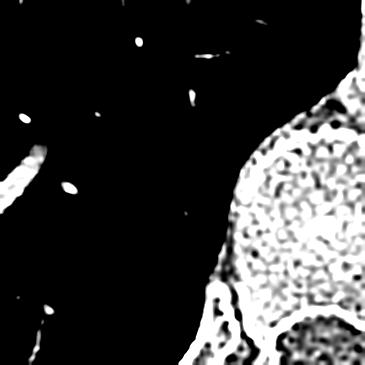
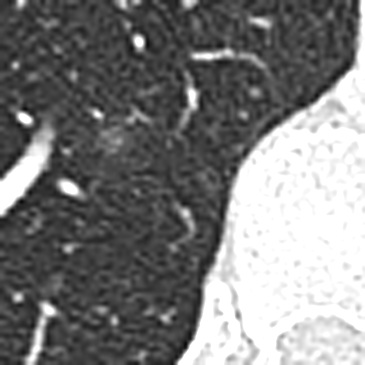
Thoracic CT, targeted axial image, shown in a soft-tissue window and a lung window.
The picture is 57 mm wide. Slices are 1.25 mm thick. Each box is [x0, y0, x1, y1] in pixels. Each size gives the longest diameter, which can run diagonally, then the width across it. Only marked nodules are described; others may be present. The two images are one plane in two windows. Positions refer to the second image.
{"findings": "Nodule in the lung, away from the chest wall, about 6 x 4 mm.", "position": "It lies within [95, 126, 125, 157].", "impression": "Nodule in the lung, 6 mm."}